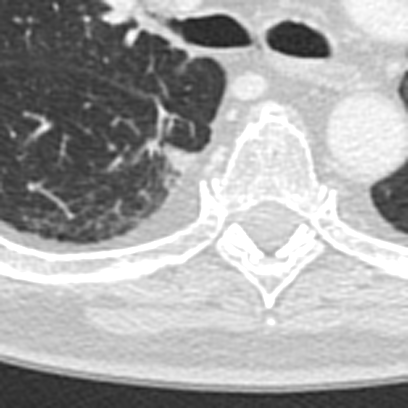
Thoracic CT, seven enlarged axial slices from top to bottom, lung window settings.
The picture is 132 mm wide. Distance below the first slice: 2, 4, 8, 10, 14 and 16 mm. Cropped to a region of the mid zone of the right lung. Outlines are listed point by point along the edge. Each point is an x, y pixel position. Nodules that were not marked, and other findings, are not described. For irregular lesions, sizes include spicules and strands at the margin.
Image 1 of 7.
This slice shows a solid nodule of about 1.1 x 0.8 cm in the mid zone of the right lung. Its edge follows 165,146 163,153 166,159 179,172 186,172 194,154 175,145.
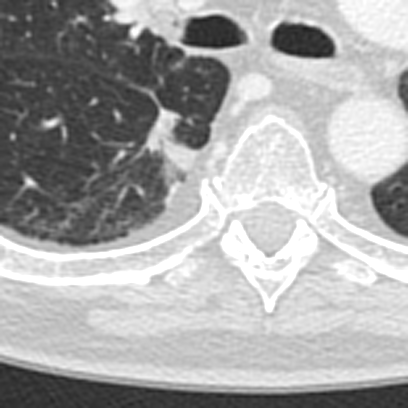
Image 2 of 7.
At this level it is about 2.5 x 1.6 cm. Its edge follows 162,108 148,134 147,152 160,158 163,182 172,183 179,176 191,172 196,151 183,145 175,136 181,121 180,116.
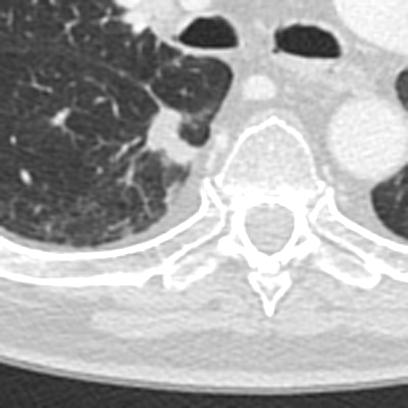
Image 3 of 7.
It measures about 2.1 x 1.6 cm on this slice. It is of uniform soft-tissue density and hides the vessels within it. Outline: 160,109 150,122 145,148 154,152 165,165 190,165 199,149 188,145 181,138 181,115 169,108.
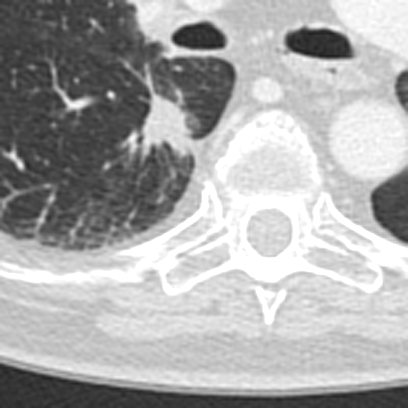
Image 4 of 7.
At this level it is about 2.5 x 1.9 cm. Its edge follows 153,95 142,125 145,156 148,157 154,149 165,146 177,154 198,157 207,148 207,143 194,137 188,114 175,103.
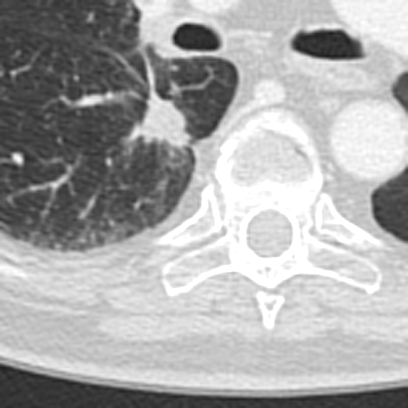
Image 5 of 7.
At this level it is about 2.2 x 1.9 cm. Its edge follows 151,90 147,97 145,119 134,128 130,140 174,146 191,143 186,120 169,100 164,100.
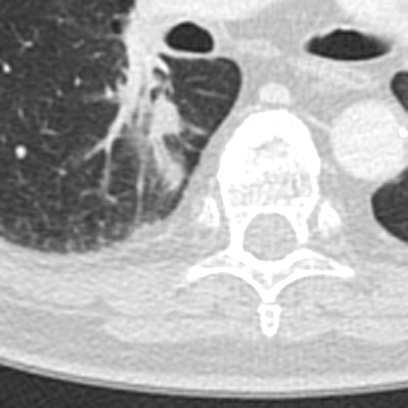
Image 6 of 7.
About 3.1 x 1.1 cm here. Its edge follows 161,95 155,102 150,122 150,148 161,178 169,188 175,189 183,180 183,169 173,159 165,138 178,135 178,106 170,98.
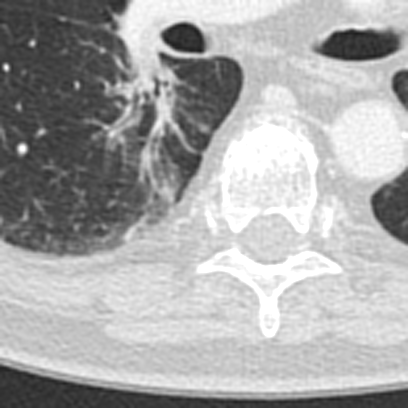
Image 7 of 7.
The nodule measures about 1.6 x 0.8 cm here. Its outline runs through 161,88 155,105 158,122 154,133 167,138 167,129 173,121 175,98 169,99.
Summary: Solid nodule in the right mid lung, up to 3.1 cm on these images.